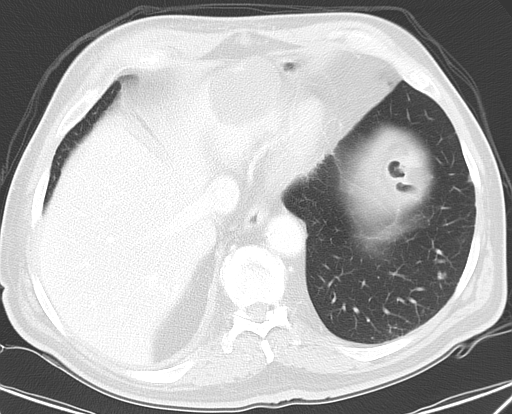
CT of the lungs, transverse slice, lung window (level -600, width 1500 HU).
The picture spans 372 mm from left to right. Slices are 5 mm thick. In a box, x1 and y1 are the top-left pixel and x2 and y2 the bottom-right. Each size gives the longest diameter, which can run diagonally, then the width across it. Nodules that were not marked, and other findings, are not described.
Description: Nodule in the left lower lobe, posterior, close to the pleura, about 7 mm. Location on the image: x1=438 y1=271 x2=446 y2=279.